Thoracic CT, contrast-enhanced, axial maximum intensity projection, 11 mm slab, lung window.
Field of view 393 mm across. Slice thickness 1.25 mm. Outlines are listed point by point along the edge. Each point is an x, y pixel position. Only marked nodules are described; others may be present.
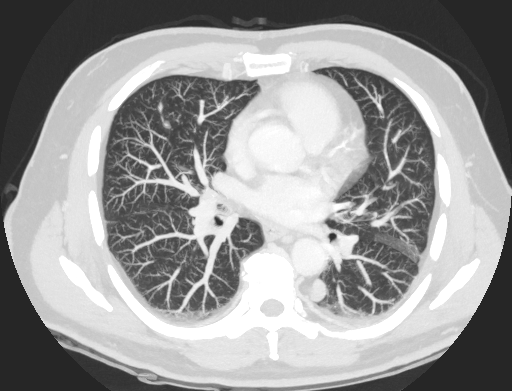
Solid lung nodule in the mid zone of the left lung, posterior, about 18 x 13 mm. Its outline runs through 319,279 317,279 314,282 310,289 310,295 312,301 320,301 325,295 326,290 325,285.